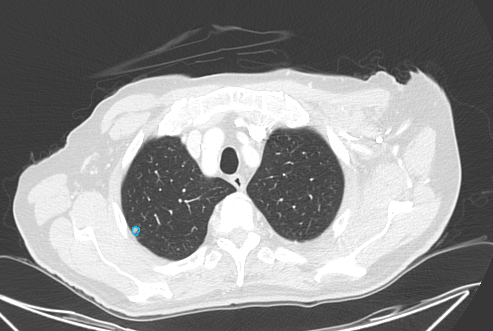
Chest CT, contrast-enhanced, axial image through the upper lungs, lung window.
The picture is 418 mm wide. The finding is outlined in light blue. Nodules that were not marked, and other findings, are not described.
- Findings: There is a lung nodule in the upper zone of the right lung, posterior, in contact with the chest wall pleura, measuring about 6 mm.
- Impression: Right upper zone: lung nodule, mean diameter 5 mm.